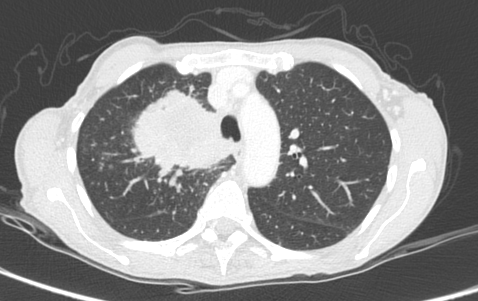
CT of the lungs, axial slice at the level of the upper lung zones, lung window settings.
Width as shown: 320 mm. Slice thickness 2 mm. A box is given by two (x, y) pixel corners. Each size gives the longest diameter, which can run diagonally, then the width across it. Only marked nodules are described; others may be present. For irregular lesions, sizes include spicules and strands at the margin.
A solid mass is seen in the right upper lung; it measures about 71 x 58 mm on this slice. It lies within (134, 91)-(238, 176).